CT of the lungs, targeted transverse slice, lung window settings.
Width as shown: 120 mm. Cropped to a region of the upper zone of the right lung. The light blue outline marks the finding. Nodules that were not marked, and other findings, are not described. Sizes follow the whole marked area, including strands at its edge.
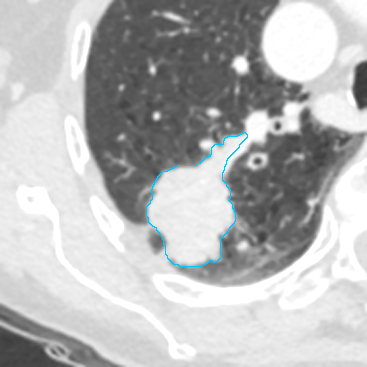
There is a solid mass in the right upper zone, measuring about 48 by 30 mm. It is of uniform soft-tissue density and hides the vessels within it. A lung mass over 3 cm is treated as cancer until proven otherwise and usually needs PET/CT and tissue sampling.